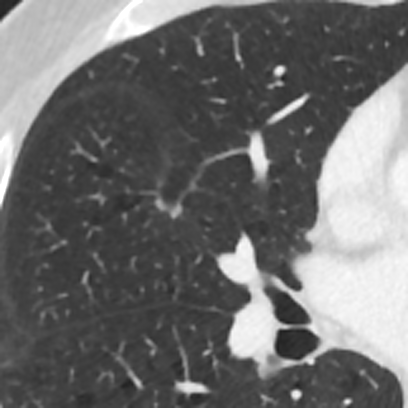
Thoracic CT, four magnified axial slices from top to bottom, lung window.
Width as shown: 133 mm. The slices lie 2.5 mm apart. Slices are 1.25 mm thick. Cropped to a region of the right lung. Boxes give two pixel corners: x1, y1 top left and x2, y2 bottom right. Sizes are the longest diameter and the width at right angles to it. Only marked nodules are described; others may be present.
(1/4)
There is a solid nodule in the right lung, measuring about 10 by 6 mm. It is larger on the slices below. Its bounding box is x1=155 y1=198 x2=184 y2=219.
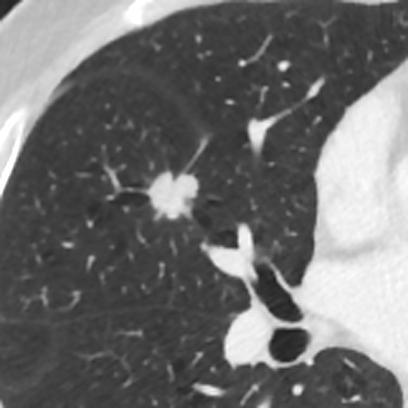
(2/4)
At this level it is about 19 by 17 mm. It is of uniform soft-tissue density and hides the vessels within it. It lies within x1=147 y1=172 x2=199 y2=219.
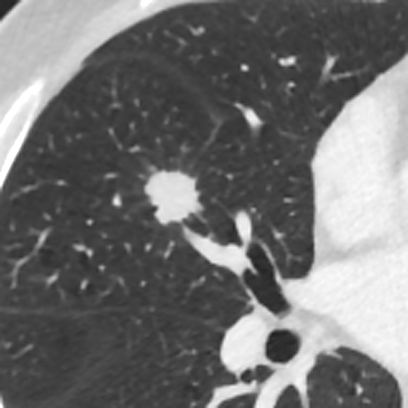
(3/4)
It measures about 21 by 18 mm on this slice. Position: x1=145 y1=172 x2=204 y2=226.
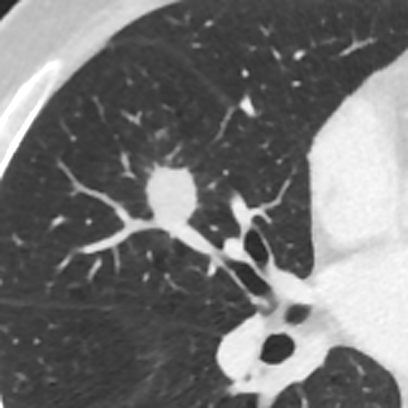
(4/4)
The nodule measures about 24 by 18 mm here. Location on the image: x1=144 y1=165 x2=197 y2=237.
Summary: Solid nodule in the right lung, up to 24 mm on these images.